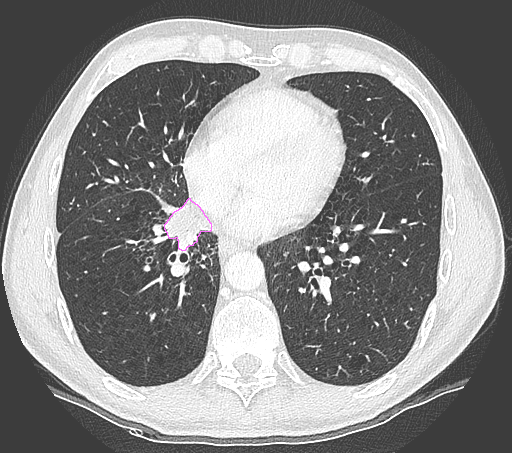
CT of the chest with intravenous contrast, transverse slice, lung window settings.
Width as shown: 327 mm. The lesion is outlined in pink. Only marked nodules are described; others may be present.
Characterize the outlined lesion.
This slice shows a solid mass of about 33 x 29 mm in the right lung.
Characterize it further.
It is of uniform soft-tissue density and hides the vessels within it.